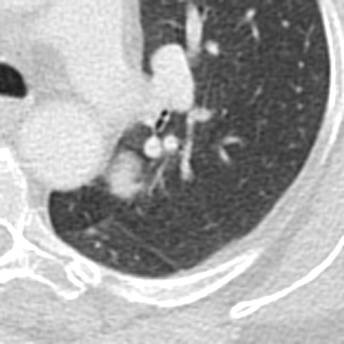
Chest CT, magnified transverse slice, lung window settings.
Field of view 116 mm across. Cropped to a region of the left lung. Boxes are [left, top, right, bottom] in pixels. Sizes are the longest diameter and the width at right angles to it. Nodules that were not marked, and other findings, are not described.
{"findings": "Solid nodule in the left lung, about 18 by 14 mm.", "position": "Its bounding box is [106, 151, 147, 202]."}